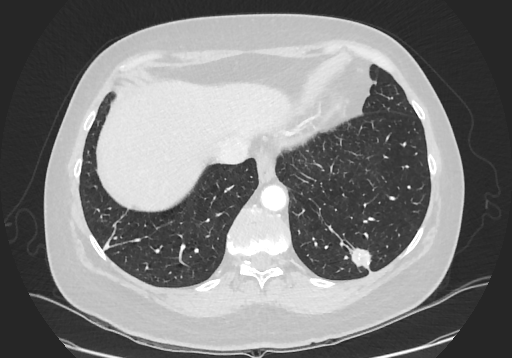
CT of the chest, series of five axial images, cranial to caudal, lung window.
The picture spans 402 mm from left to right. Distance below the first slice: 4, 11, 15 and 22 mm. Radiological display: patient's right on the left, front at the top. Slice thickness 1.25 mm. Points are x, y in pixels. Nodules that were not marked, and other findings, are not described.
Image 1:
Solid nodule in the left lower lobe, posteriorly, about 1.8 x 1.3 cm. It lies at (361, 258).
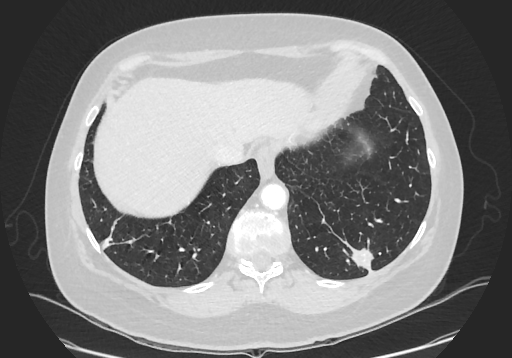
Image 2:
There is a solid nodule in the left lower lobe, posteriorly, measuring about 2.0 x 1.5 cm. It lies at (363, 258).
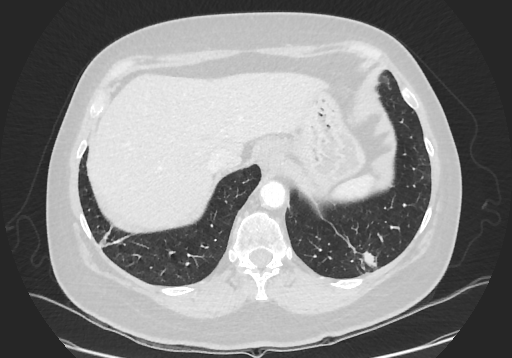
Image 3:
There is a solid nodule in the left lower lobe, posteriorly, measuring about 1.3 x 0.7 cm. It lies at (369, 258).
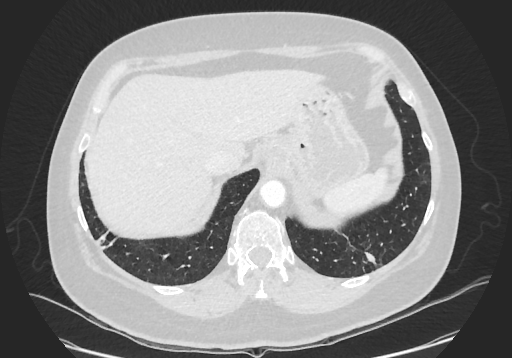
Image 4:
Solid nodule in the left lower lobe, posterior, about 1.0 x 0.4 cm. Position: (371, 258).
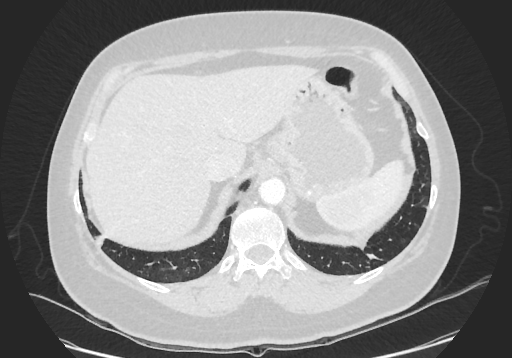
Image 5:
Two nodules are seen on this slice. (1) Solid nodule, 1.0 x 0.6 cm, in the right lower lobe, at (101, 238). (2) 0.7 x 0.4 cm solid nodule in the left lower lobe, posteriorly, at (371, 256).
Impression: Multiple pulmonary nodules in both lungs.